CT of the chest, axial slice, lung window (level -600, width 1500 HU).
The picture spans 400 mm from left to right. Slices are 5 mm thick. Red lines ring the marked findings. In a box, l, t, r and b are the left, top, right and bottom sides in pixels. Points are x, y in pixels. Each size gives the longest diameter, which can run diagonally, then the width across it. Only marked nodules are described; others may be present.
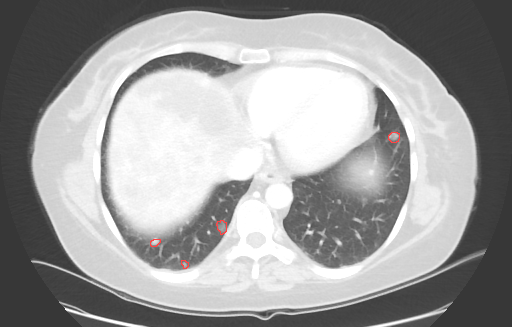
On this image: There are four pulmonary nodules on this slice. (1) Pulmonary nodule, 7 x 4 mm, in the lower zone of the right lung, posteriorly, within l=151, t=240, r=159, b=245. (2) 5 mm pulmonary nodule in the right lower zone, posterior, abutting the pleura, at (184, 263). (3) 10 x 7 mm solid pulmonary nodule in the right lower lobe, posteriorly, within l=217, t=221, r=225, b=233. (4) 8 mm pulmonary nodule in the lower zone of the left lung, within l=389, t=133, r=398, b=141.
Summary: Multiple pulmonary nodules in both lungs, up to 10 mm here.